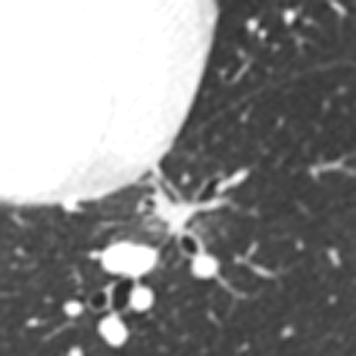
CT of the chest, eight magnified axial slices from top to bottom, lung window settings.
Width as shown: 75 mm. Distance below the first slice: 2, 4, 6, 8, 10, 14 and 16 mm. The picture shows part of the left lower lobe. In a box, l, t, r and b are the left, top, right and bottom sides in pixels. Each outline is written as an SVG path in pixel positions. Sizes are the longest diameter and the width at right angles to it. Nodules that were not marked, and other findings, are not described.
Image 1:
There is a solid pulmonary nodule in the left lower lobe, measuring about 14 by 10 mm. Outline: M158 191V219L170 225L173 234H179L199 211L224 205L173 208Z.
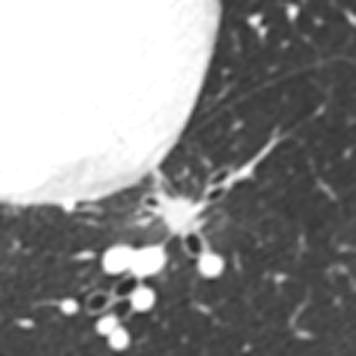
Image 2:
It measures about 11 by 8 mm on this slice. Its bounding box is l=161, t=196, r=206, b=234.
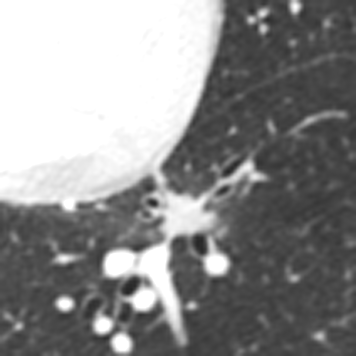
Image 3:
The pulmonary nodule measures about 11 by 9 mm here. It is dense throughout, with no ground-glass part. It lies within l=163, t=195, r=214, b=237.
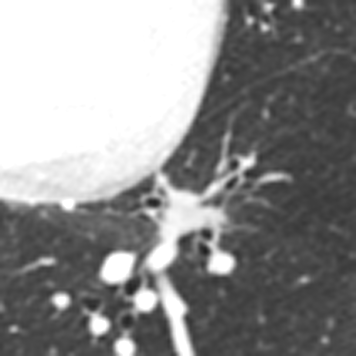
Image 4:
At this level it is about 14 by 9 mm. Its bounding box is l=162, t=195, r=227, b=237.
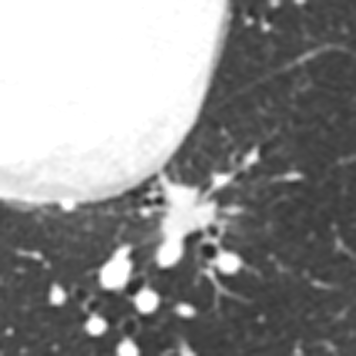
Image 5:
It measures about 12 by 11 mm on this slice. Position: l=165, t=188, r=217, b=241.
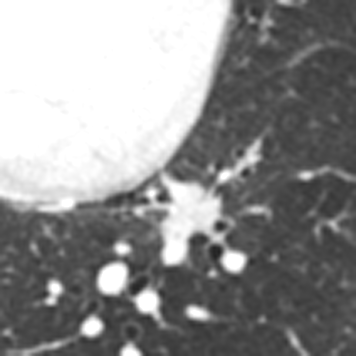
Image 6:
It measures about 12 by 11 mm on this slice. Its bounding box is l=171, t=185, r=219, b=236.
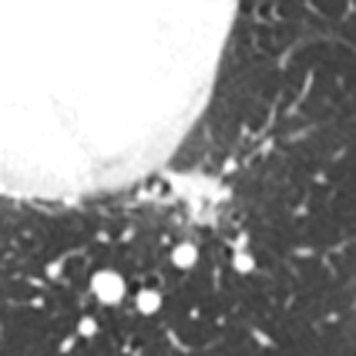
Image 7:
At this level it is about 11 by 6 mm. Location on the image: l=169, t=175, r=220, b=197.
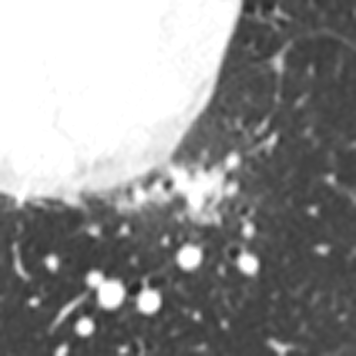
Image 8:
The pulmonary nodule measures about 11 by 9 mm here. It lies within l=175, t=171, r=224, b=207.
IMPRESSION: Solid pulmonary nodule in the left lower lobe, up to 14 mm on these images.